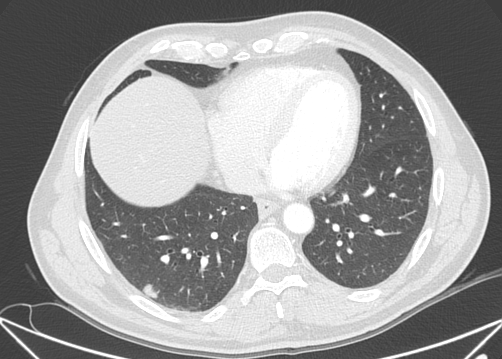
Chest CT, axial slice, lung window (level -600, width 1600 HU).
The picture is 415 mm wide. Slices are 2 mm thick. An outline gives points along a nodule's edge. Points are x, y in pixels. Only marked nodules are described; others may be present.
Description: There is a solid pulmonary nodule in the right lower lung, posterior, measuring about 1.4 x 0.9 cm. Outline: 144,288 143,291 148,296 152,298 157,298 157,294 153,290 151,285 148,285.